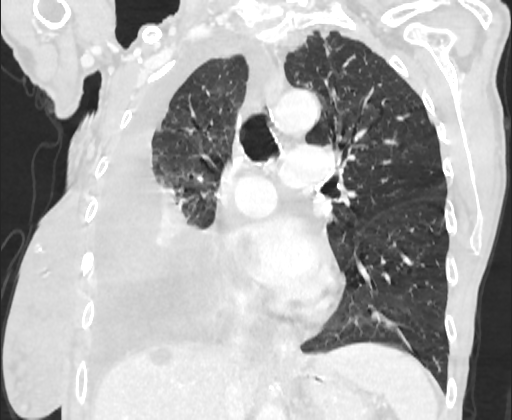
CT of the lungs, contrast-enhanced, coronal reformat, lung window.
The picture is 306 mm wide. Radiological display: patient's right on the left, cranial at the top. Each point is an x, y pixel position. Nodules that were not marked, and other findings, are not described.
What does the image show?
This plane shows a subsolid nodule of about 6 by 4 mm in the left upper lobe.
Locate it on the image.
Location on the image: (328, 48).